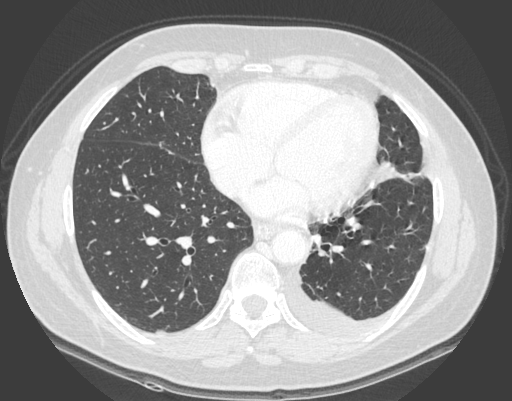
CT of the lungs with intravenous contrast, series of seven axial images, cranial to caudal, lung window (level -600, width 1600 HU).
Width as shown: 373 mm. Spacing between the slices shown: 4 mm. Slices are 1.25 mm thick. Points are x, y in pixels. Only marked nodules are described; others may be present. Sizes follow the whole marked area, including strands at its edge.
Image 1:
There is a solid lesion in the left lower lung, measuring about 2.4 x 1.5 cm. It is dense throughout, with no ground-glass part. Position: (385, 172).
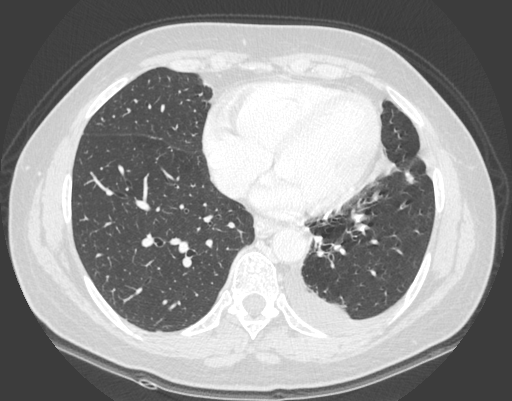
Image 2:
There is a cluster of touching nodules or irregular nodule in the lower zone of the left lung, measuring about 2.8 x 1.5 cm. Location on the image: (383, 164).
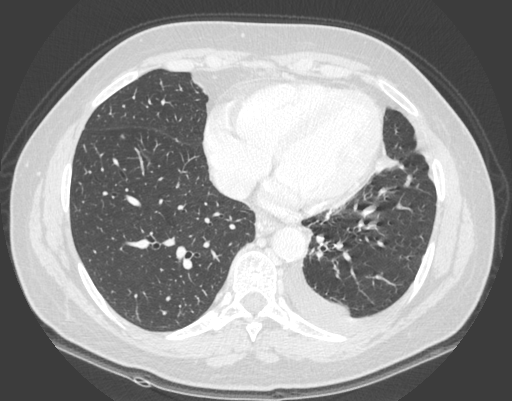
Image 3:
A solid lesion is seen in the lower zone of the left lung; it measures about 1.8 x 1.2 cm on this slice. It lies at (384, 162).
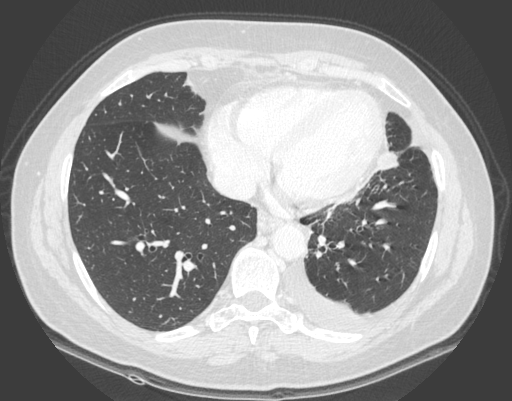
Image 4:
There is a solid lesion in the left lower zone, measuring about 1.8 x 1.4 cm. Location on the image: (388, 160).
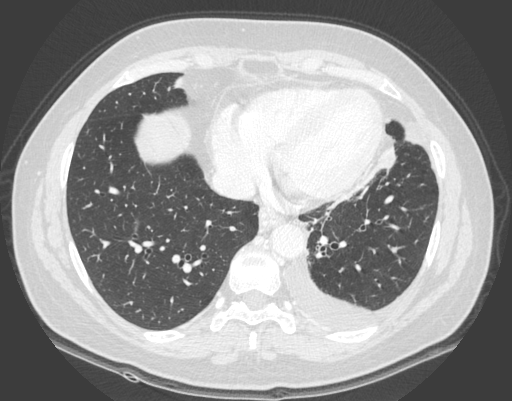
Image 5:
This slice shows a solid lesion of about 2.0 x 1.4 cm in the left lower lung. It lies at (387, 160).
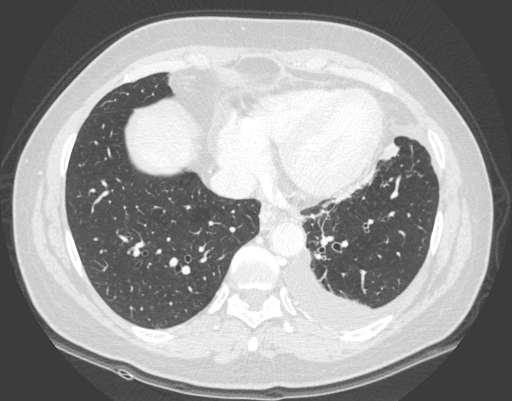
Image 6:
There is a solid lesion in the left lower zone, measuring about 1.7 x 1.1 cm. It is larger on the slices above. It lies at (392, 150).
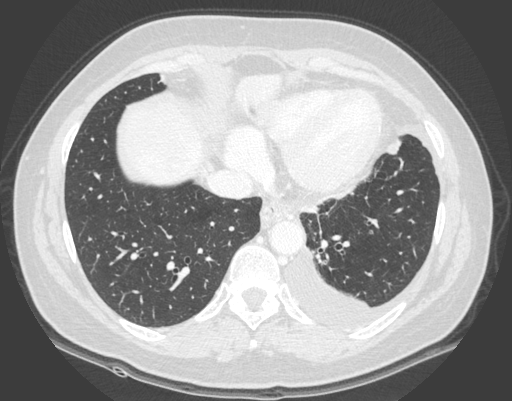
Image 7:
A solid lesion is seen in the lower zone of the left lung; it measures about 1.2 x 0.8 cm on this slice. This slice passes near its lower edge. Location on the image: (393, 148).
IMPRESSION: Solid lesion in the left lower zone, up to 2.8 cm on these images.